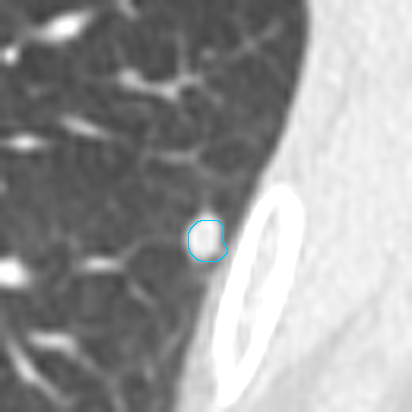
Thoracic CT, targeted axial image, lung window (level -600, width 1500 HU).
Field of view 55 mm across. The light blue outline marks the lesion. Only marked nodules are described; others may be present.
{"findings": "This slice shows a solid nodule of about 6 mm in the lung."}